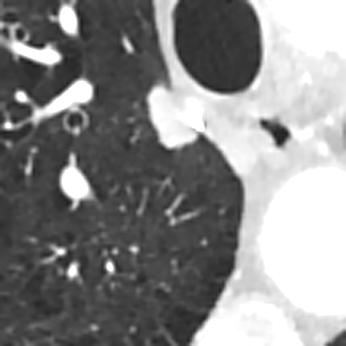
Thoracic CT, magnified axial slice, lung window (level -550, width 1400 HU).
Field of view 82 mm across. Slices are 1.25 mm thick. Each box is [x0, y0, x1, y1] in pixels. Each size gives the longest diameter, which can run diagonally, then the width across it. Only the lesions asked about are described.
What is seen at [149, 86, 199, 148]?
Solid nodule in the lung, abutting the mediastinal or hilar structures, about 1.6 x 0.9 cm. It is of uniform soft-tissue density and hides the vessels within it.